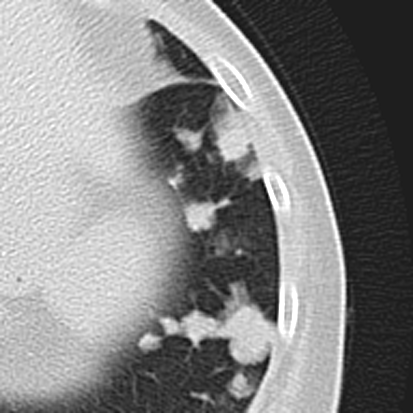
CT of the chest, targeted axial image, lung window settings.
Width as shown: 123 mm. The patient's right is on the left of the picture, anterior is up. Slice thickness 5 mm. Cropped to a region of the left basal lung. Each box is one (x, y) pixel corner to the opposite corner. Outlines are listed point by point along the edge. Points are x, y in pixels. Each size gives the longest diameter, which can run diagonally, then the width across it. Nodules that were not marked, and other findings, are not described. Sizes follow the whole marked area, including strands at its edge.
On this image: This slice shows at least six lesions. (1) 0.6 x 0.5 cm nodule in the left lung, outline 140,340 140,347 147,352 160,347 158,336 144,336. (2) Nodule, 0.8 x 0.5 cm, in the left lung, within (170, 163) to (186, 188). (3) Nodule, 1.0 x 0.8 cm, in the left lung, outline 173,129 172,134 187,149 187,153 194,156 201,147 203,132. (4) Solid nodule, 1.1 x 1.0 cm, in the basal zone of the left lung, outline 209,200 193,202 187,207 187,220 196,235 208,233 214,226 212,214 216,205. (5) 3.4 x 2.6 cm group of merging nodules or irregular mass in the left lung, outline 161,320 171,337 194,343 222,339 239,368 256,367 272,341 272,323 251,302 244,280 228,283 228,299 216,318 194,310 179,320. (6) 2.9 x 1.1 cm solid nodule in the left lung, abutting the pleura, within (207, 89) to (259, 180).
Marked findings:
Multiple pulmonary lesions, up to 3.4 cm here.